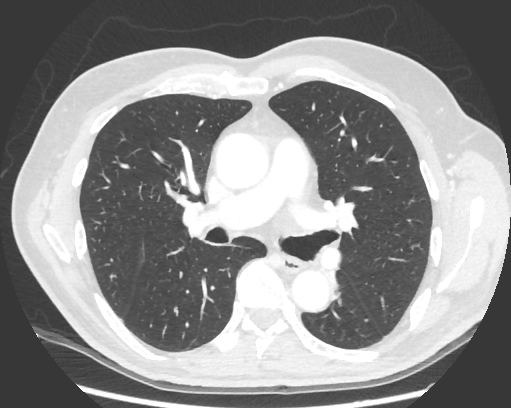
CT of the lungs, axial slice, lung window settings.
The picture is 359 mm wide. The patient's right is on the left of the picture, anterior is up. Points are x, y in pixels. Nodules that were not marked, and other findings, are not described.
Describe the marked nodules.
This slice shows two pulmonary nodules. (1) Nodule, 0.4 x 0.2 cm, in the right mid zone, at (111, 259). (2) Nodule, 0.4 x 0.4 cm, in the mid zone of the left lung, posterior, at (366, 320).